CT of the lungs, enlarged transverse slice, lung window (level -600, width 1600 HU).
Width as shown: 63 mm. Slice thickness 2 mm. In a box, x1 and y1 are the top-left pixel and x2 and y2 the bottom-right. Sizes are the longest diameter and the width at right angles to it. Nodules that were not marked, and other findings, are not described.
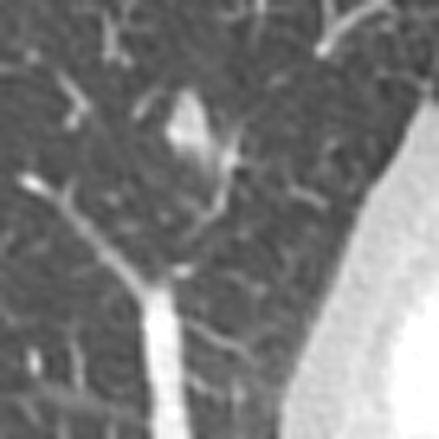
- Findings: Solid nodule in the lung, about 9 by 6 mm.
- Position: x1=174 y1=93 x2=218 y2=147.